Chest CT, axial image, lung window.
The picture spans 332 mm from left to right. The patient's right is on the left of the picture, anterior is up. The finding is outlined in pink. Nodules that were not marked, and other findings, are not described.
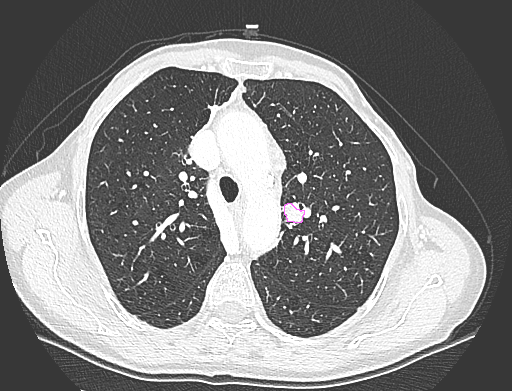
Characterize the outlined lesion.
Solid lung nodule in the left upper lobe, abutting the mediastinal or hilar structures, about 1.4 x 1.1 cm.